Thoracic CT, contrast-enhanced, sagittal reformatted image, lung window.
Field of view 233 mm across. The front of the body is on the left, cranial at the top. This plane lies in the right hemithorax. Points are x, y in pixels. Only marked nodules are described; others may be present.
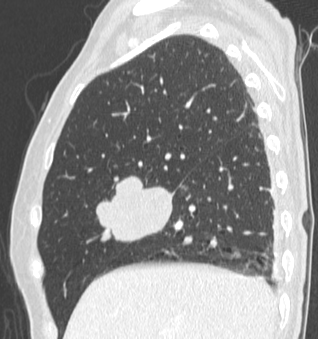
A solid mass is seen in the right lung; it measures about 58 by 46 mm on this plane. Location on the image: (134, 212).